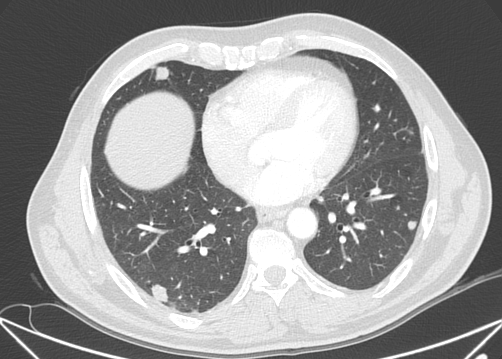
Thoracic CT with intravenous contrast, an overview slice, then enlarged views.
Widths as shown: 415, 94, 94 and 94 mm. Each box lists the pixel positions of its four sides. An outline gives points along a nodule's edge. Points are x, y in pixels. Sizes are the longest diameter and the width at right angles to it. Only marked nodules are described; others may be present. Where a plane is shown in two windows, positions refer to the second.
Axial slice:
This slice shows four pulmonary nodules. (1) 1.9 x 1.4 cm solid nodule in the right lower lung, posterior, abutting the pleura, outline (152, 286) (152, 296) (155, 299) (166, 303) (168, 299) (167, 289) (158, 284). (2) Solid nodule, 1.4 x 1.2 cm, in the right lower zone, anteriorly, within left=156, top=67, right=169, bottom=80. (3) 0.4 x 0.3 cm nodule in the lower zone of the left lung, at (398, 208). (4) 0.8 x 0.8 cm nodule in the left lower lung, posteriorly, against the costal pleura, within left=408, top=221, right=416, bottom=230.
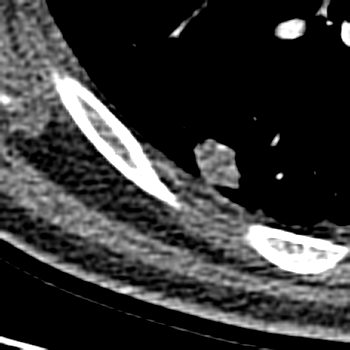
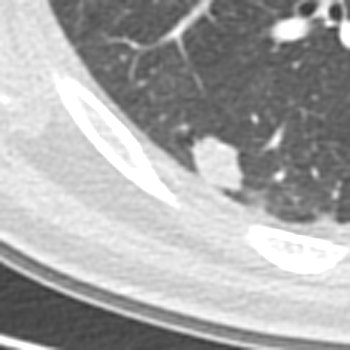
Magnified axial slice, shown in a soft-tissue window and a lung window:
A solid nodule is seen in the lower zone of the right lung, abutting the pleura; it measures about 1.9 x 1.4 cm on this slice. It is of uniform soft-tissue density and hides the vessels within it. On the soft-tissue window it remains visible, about 10 HU. Its edge follows (194, 142) (193, 171) (196, 176) (222, 192) (238, 195) (245, 180) (241, 151) (212, 135).
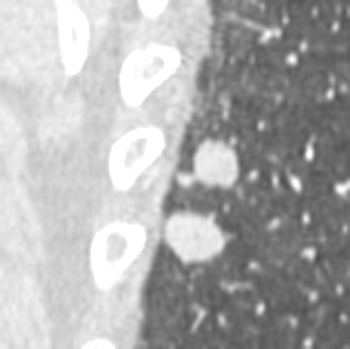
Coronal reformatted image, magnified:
Two nodules are seen on this plane. (1) 1.8 x 1.5 cm solid nodule in the right lung, outline (167, 219) (169, 249) (182, 262) (211, 263) (226, 250) (222, 228) (205, 213) (173, 212). (2) Solid nodule, 1.8 x 1.4 cm, in the right lower zone, outline (179, 176) (184, 185) (198, 181) (206, 185) (232, 185) (241, 172) (238, 151) (231, 145) (201, 145) (194, 154) (192, 170).
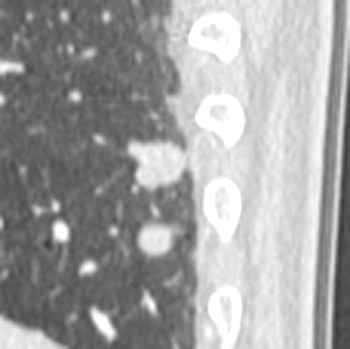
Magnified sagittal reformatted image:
Two nodules are seen on this plane. (1) Solid nodule, 1.7 x 1.4 cm, in the right lower zone, outline (128, 147) (126, 154) (135, 158) (138, 166) (136, 179) (142, 184) (174, 185) (184, 178) (187, 157) (180, 145). (2) Solid nodule, 1.3 x 1.1 cm, in the right lung, outline (179, 223) (165, 223) (160, 219) (146, 223) (139, 236) (144, 254) (150, 259) (163, 259) (171, 254) (182, 232).
Conclusion: These slices show multiple nodules in both lungs.